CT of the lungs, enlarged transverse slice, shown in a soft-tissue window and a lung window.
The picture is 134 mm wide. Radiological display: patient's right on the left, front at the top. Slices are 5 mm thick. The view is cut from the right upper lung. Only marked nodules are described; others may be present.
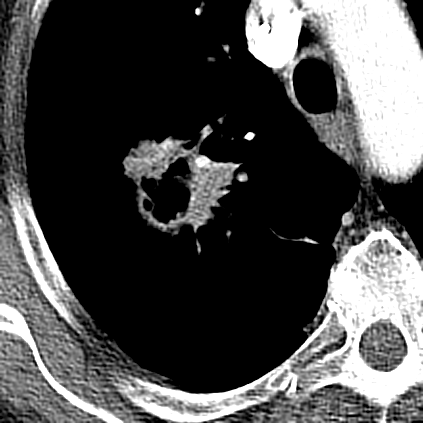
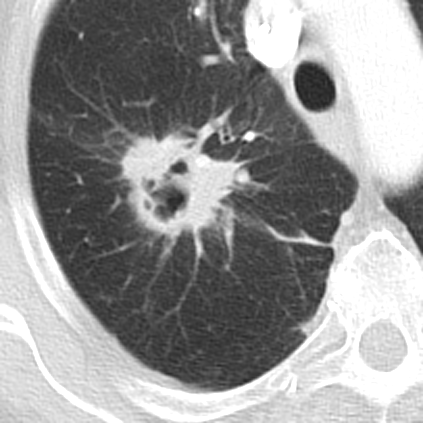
A solid mass is seen in the upper zone of the right lung, away from the chest wall; it measures about 37 by 35 mm on this slice. It contains a lucency, either an air bronchogram or cavitation.